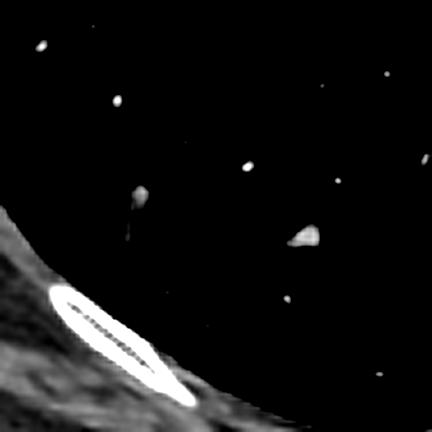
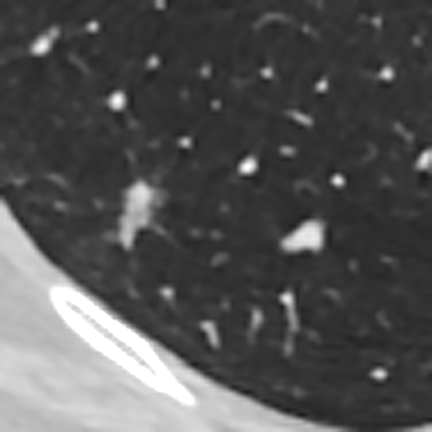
Thoracic CT, enlarged axial slice, shown in a soft-tissue window and a lung window.
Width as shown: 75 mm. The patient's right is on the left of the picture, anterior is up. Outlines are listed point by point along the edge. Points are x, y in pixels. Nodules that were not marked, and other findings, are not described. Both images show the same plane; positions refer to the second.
This slice shows a solid nodule of about 14 by 6 mm in the lung, close to the pleura. Its outline runs through 147,179 134,185 124,205 124,249 130,255 137,249 137,237 155,222 155,191.